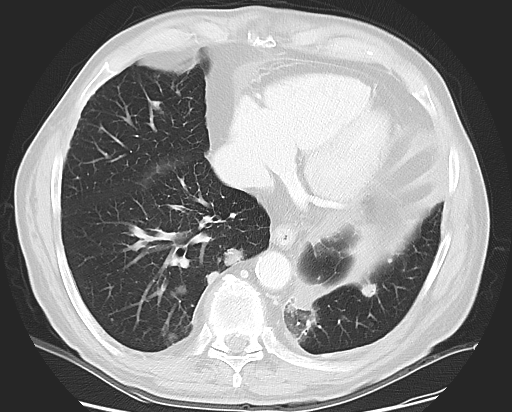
CT of the chest with intravenous contrast, seven axial slices from top to bottom, lung window.
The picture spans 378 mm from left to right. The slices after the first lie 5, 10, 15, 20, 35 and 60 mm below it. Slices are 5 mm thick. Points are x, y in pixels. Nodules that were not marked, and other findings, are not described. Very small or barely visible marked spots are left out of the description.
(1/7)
This slice shows five pulmonary lesions. (1) Lung nodule, 11 x 7 mm, in the right lower lung, posteriorly, surrounded by aerated lung, at (181, 290). (2) Lung nodule, 11 x 7 mm, in the right lower zone, posteriorly, at (212, 277). (3) 18 x 14 mm solid lung nodule, at (232, 257). (4) 32 x 20 mm solid mass in the left lung, at (301, 299). (5) Lung nodule, 10 x 6 mm, in the left lung, at (369, 291).
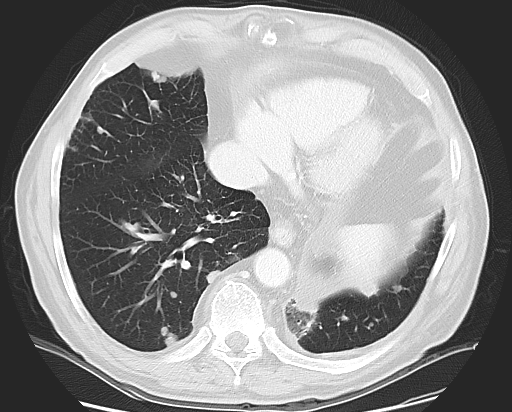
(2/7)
At least six nodules are seen on this slice. (1) 3 mm lung nodule in the lower zone of the right lung, posteriorly, close to the pleura, at (112, 319). (2) Lung nodule, 10 x 8 mm, in the lower zone of the right lung, anterior, away from the chest wall, at (155, 104). (3) 9 mm lung nodule in the right lower lung, posteriorly, at (172, 337). (4) Lung nodule, 12 x 6 mm, in the lower zone of the right lung, posteriorly, at (212, 277). (5) Lung nodule, 14 x 8 mm, in the left lung, posteriorly, at (313, 319). (6) Lung nodule, 13 x 10 mm, in the left lung, at (369, 291).
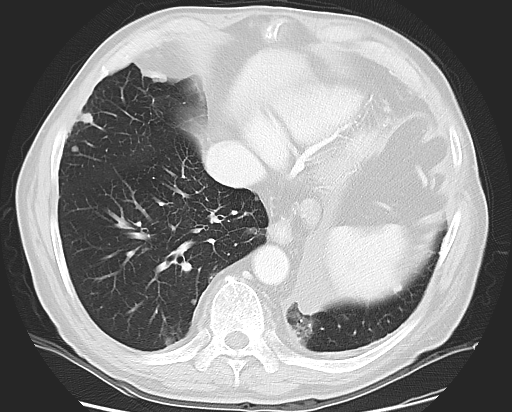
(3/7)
This slice shows at least seven nodules. (1) Lung nodule, 6 x 4 mm, in the right lower lung, anteriorly, at (100, 130). (2) 9 mm lung nodule in the lower zone of the right lung, anteriorly, surrounded by aerated lung, at (154, 105). (3) Lung nodule, 12 x 9 mm, in the lower zone of the right lung, anterior, at (159, 78). (4) 14 x 12 mm lung nodule in the lower zone of the right lung, posterior, at (171, 338). (5) 13 x 7 mm lung nodule in the lower zone of the right lung, posteriorly, at (211, 277). (6) 4 mm lung nodule in the left lung, posteriorly, away from the chest wall, at (344, 317). (7) Lung nodule, 9 x 7 mm, in the left lung, at (398, 288).
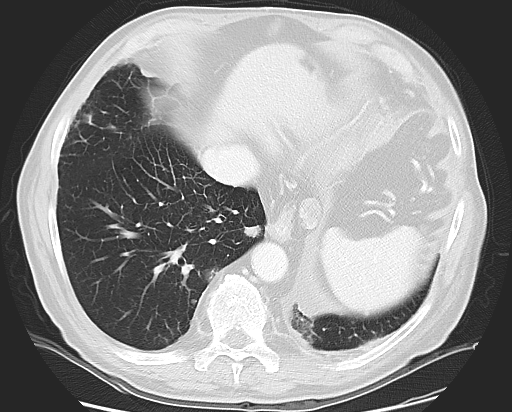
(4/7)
There are three pulmonary nodules on this slice. (1) 10 x 8 mm lung nodule in the right lower lung, anteriorly, close to the pleura, at (87, 118). (2) 6 mm lung nodule in the lower zone of the right lung, posteriorly, at (194, 301). (3) Lesion, 30 x 17 mm, in the left lung, posteriorly, at (303, 325).
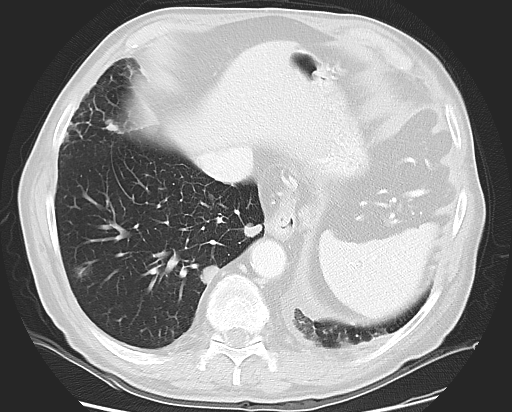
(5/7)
Two nodules are seen on this slice. (1) Lung nodule, 13 x 9 mm, in the right lower lobe, posterior, at (209, 273). (2) Lung nodule, 13 x 10 mm, in contact with the chest wall pleura, at (254, 231).
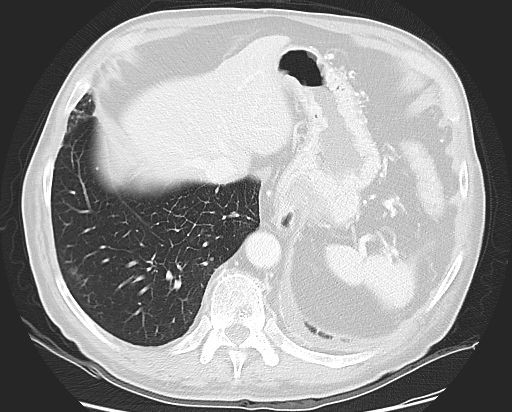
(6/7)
There is a lung nodule in the lower zone of the right lung, posterior, peripheral, measuring about 17 x 13 mm. It lies about 4 mm from the chest wall pleura. Location on the image: (77, 274).
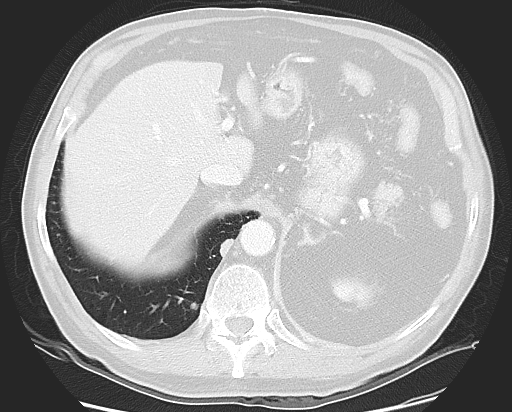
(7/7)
There is a lung nodule in the lower zone of the right lung, measuring about 16 x 9 mm. It lies at (226, 248).
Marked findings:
These slices show multiple lesions in both lungs.